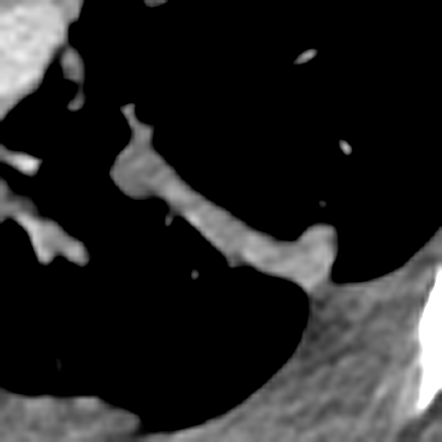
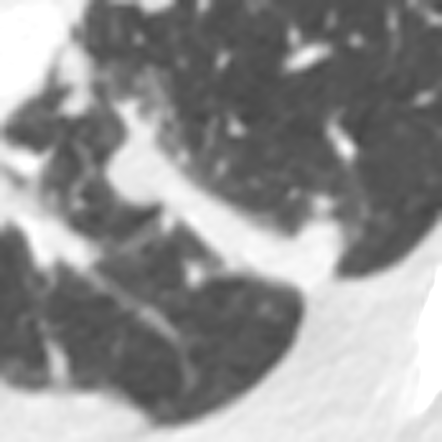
CT of the chest, multiplanar views of a nodule.
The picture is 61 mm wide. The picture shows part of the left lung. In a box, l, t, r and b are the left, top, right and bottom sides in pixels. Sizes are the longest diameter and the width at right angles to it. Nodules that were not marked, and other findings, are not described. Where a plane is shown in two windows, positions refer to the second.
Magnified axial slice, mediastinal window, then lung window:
There are two pulmonary nodules on this slice. (1) Nodule, 9 by 6 mm, in the left lung, surrounded by aerated lung, within l=112, t=148, r=162, b=207. (2) 10 by 6 mm solid nodule in the left lung, within l=300, t=198, r=344, b=268.
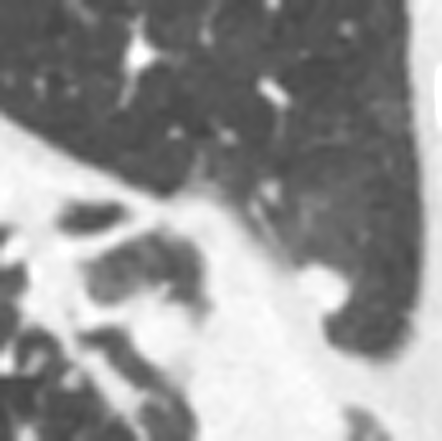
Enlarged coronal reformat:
There is a solid nodule in the left lung, measuring about 8 mm. Position: l=301, t=267, r=348, b=317.
IMPRESSION: Multiple pulmonary nodules in the left lung.